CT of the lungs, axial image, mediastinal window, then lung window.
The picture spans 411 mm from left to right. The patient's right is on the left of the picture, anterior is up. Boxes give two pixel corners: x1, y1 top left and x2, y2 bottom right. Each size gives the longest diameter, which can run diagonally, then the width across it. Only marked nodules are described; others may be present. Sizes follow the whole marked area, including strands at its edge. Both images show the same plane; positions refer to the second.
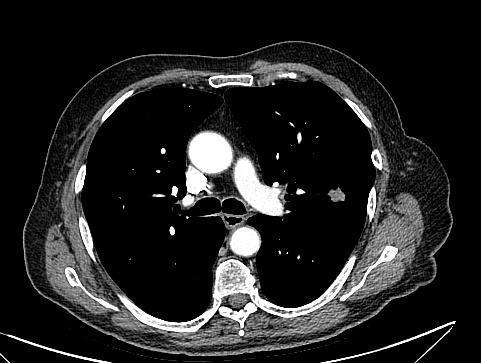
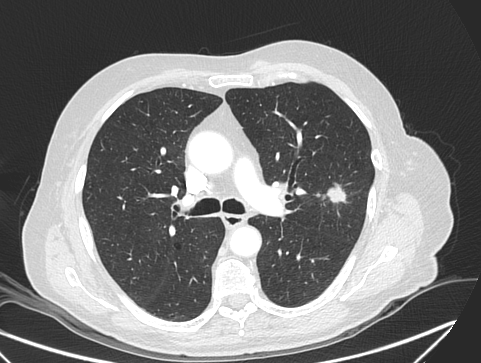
Findings: A solid nodule is seen in the mid zone of the left lung, away from the chest wall; it measures about 2.5 x 1.8 cm on this slice. It is of soft-tissue attenuation, about 20 HU. Its bounding box is x1=318 y1=182 x2=346 y2=203.
IMPRESSION: Left mid lung: solid nodule, 2.5 cm.